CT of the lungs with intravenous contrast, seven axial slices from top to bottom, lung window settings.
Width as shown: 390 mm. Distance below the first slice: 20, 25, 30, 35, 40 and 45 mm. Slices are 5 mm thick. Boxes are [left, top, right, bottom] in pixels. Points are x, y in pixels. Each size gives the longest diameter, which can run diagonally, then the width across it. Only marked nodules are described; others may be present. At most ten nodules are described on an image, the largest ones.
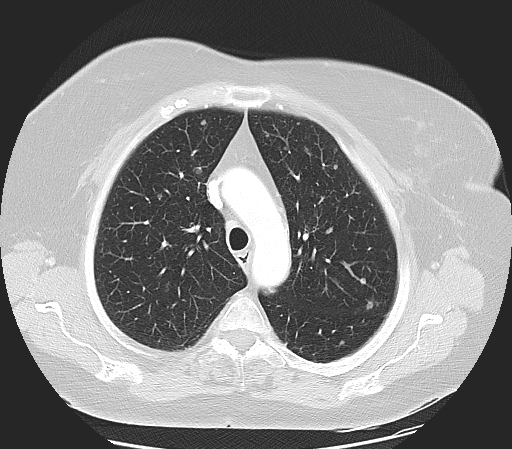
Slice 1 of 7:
This slice shows seven pulmonary nodules. (1) 4 mm nodule in the right upper lung, away from the chest wall, at (160, 195). (2) 5 mm nodule in the upper zone of the right lung, anterior, within [196, 170, 202, 173]. (3) Nodule, 5 mm, in the right upper zone, anteriorly, subpleural, at (203, 123). (4) 4 mm nodule in the left upper lung, anteriorly, peripheral, at (335, 167). (5) Nodule, 3 mm, in the upper zone of the left lung, posterior, peripheral, at (342, 343). (6) 5 mm nodule in the left upper zone, surrounded by aerated lung, at (363, 281). (7) Nodule, 5 mm, in the left upper lung, posteriorly, within [367, 303, 373, 309].
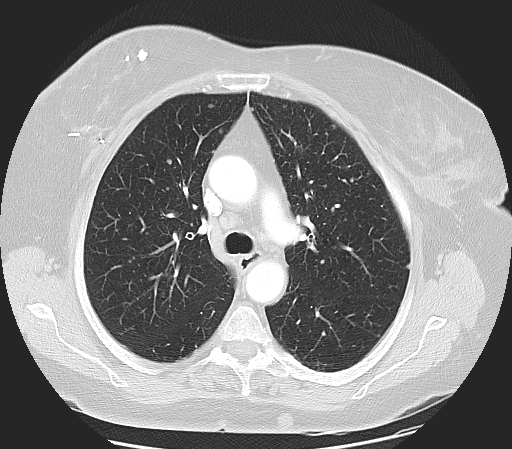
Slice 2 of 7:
A nodule is seen in the right lung, anterior, surrounded by aerated lung; it measures about 4 mm on this slice. Position: (169, 161).
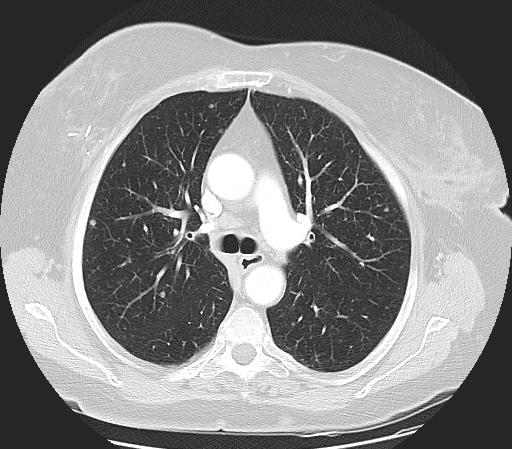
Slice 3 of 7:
There are six pulmonary nodules on this slice. (1) Nodule, 6 mm, in the right lung, at (93, 223). (2) 5 mm nodule in the right lung, posterior, away from the chest wall, at (163, 294). (3) Nodule, 4 mm, in the right lung, anterior, subpleural, at (211, 105). (4) Nodule, 4 mm, in the right lung, anteriorly, at (222, 130). (5) 4 mm nodule in the left lung, posteriorly, away from the chest wall, at (293, 324). (6) Nodule, 4 mm, in the left lung, close to the pleura, at (387, 209).
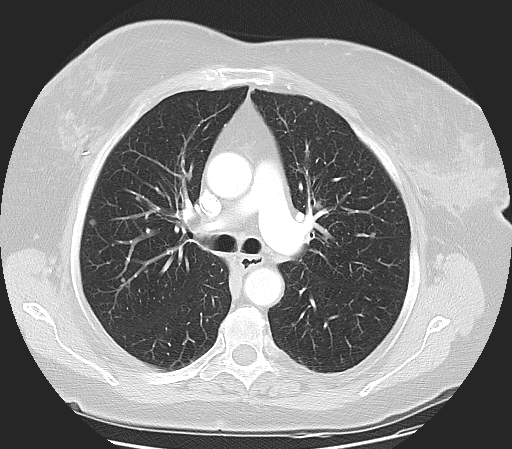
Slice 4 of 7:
There are four pulmonary nodules on this slice. (1) 6 x 4 mm nodule in the right lung, within [88, 220, 96, 224]. (2) Nodule, 4 mm, in the right lung, away from the chest wall, at (123, 280). (3) 3 mm nodule in the left lung, anteriorly, at (311, 103). (4) Nodule, 5 mm, in the left mid lung, surrounded by aerated lung, at (372, 235).
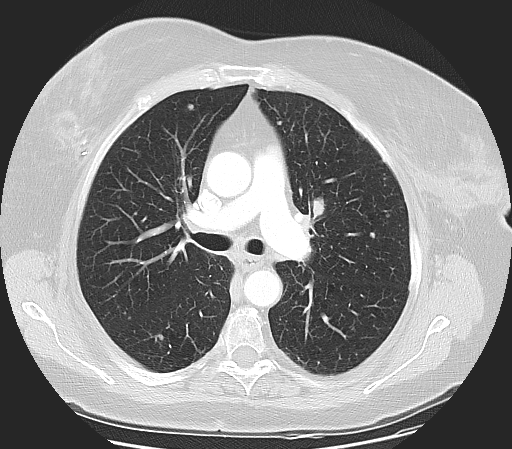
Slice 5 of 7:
Seven nodules are seen on this slice. (1) 3 mm nodule in the right mid lung, posterior, away from the chest wall, at (129, 318). (2) Nodule, 4 mm, in the mid zone of the right lung, posteriorly, surrounded by aerated lung, at (161, 337). (3) 4 mm nodule in the right mid zone, anteriorly, at (191, 107). (4) Nodule, 4 mm, in the left mid lung, anteriorly, at (280, 123). (5) 13 x 8 mm solid nodule in the left mid zone, within [314, 198, 324, 214]. (6) Nodule, 6 x 4 mm, in the left mid lung, surrounded by aerated lung, at (372, 235). (7) 3 mm nodule in the left mid lung, at (388, 216).
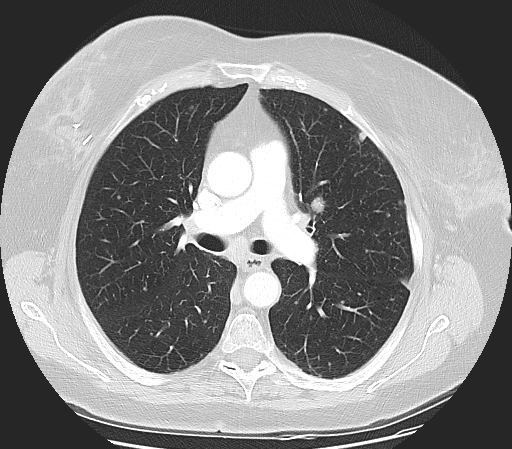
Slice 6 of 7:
This slice shows eight pulmonary nodules. (1) 3 mm nodule in the right mid zone, away from the chest wall, at (107, 225). (2) Nodule, 4 mm, in the right mid zone, away from the chest wall, at (119, 197). (3) 3 mm nodule in the right mid zone, posterior, surrounded by aerated lung, at (151, 334). (4) Nodule, 3 mm, in the mid zone of the left lung, posteriorly, away from the chest wall, at (296, 303). (5) 12 x 10 mm solid nodule in the mid zone of the left lung, within [312, 198, 324, 213]. (6) 3 mm nodule in the left mid lung, anteriorly, subpleural, at (326, 110). (7) 4 mm nodule in the left mid zone, posteriorly, away from the chest wall, at (343, 301). (8) 7 x 5 mm nodule in the mid zone of the left lung, anterior, in contact with the chest wall pleura, within [359, 133, 366, 143].
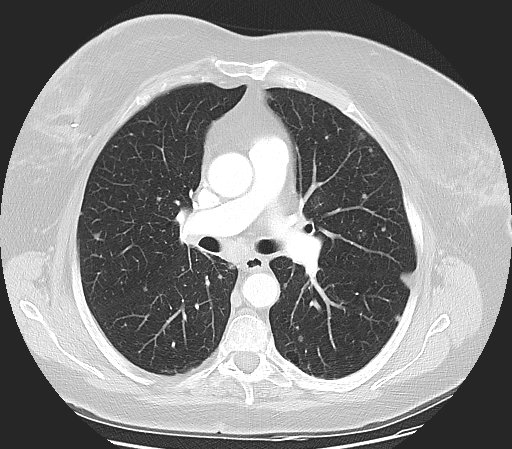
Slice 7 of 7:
There are 11 pulmonary nodules on this slice. (1) Nodule, 5 mm, in the mid zone of the right lung, at (96, 236). (2) 3 mm nodule in the right mid lung, surrounded by aerated lung, at (145, 289). (3) Nodule, 5 mm, in the right mid zone, away from the chest wall, at (159, 199). (4) 5 mm nodule in the mid zone of the right lung, away from the chest wall, at (220, 278). (5) Nodule, 4 x 2 mm, in the mid zone of the left lung, at (285, 286). (6) 4 mm nodule in the left mid lung, posteriorly, surrounded by aerated lung, at (300, 338). (7) Nodule, 3 mm, in the left mid lung, anteriorly, away from the chest wall, at (327, 137). (8) 3 mm nodule in the left mid zone, anteriorly, peripheral, at (371, 150). (9) Nodule, 4 mm, in the mid zone of the left lung, away from the chest wall, at (383, 229). (10) Nodule, 4 mm, in the left mid zone, posterior, abutting the pleura, at (398, 316).
Impression: Multiple pulmonary nodules in both lungs.